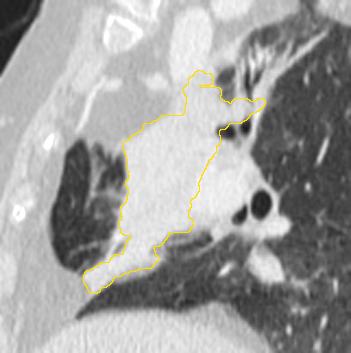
CT of the chest, targeted sagittal reconstruction, lung window.
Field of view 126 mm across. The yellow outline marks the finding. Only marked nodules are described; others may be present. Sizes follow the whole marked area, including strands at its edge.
Description: This plane shows an irregular solid mass of about 9.2 x 3.8 cm in the lung.
Conclusion: 9.2 cm solid mass in the lung.